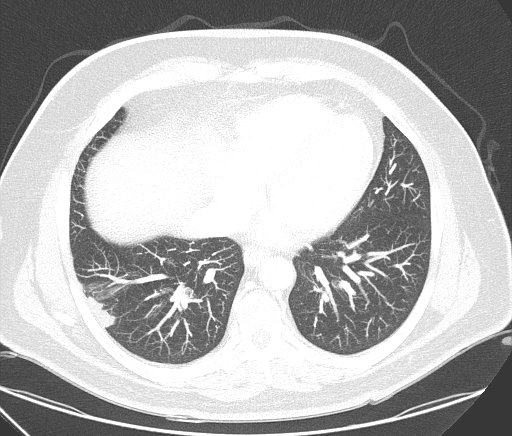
Thoracic CT, axial maximum intensity projection, 9 mm slab, lung window settings.
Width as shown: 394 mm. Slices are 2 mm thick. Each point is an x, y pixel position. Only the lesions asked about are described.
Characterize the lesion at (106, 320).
Solid mass in the right lower lobe, posterior, about 30 by 14 mm.